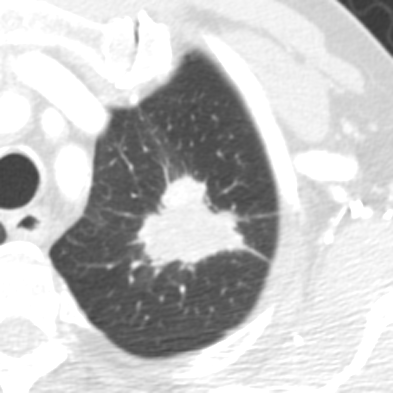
CT of the chest, magnified transverse slice, lung window.
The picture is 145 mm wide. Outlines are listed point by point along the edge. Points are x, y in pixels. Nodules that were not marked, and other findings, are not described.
Irregularly shaped solid mass in the lung, about 3.8 x 3.4 cm. It is dense throughout, with no ground-glass part. Its edge follows (203, 184) (188, 177) (168, 184) (166, 208) (139, 232) (154, 264) (242, 246) (233, 217) (205, 208).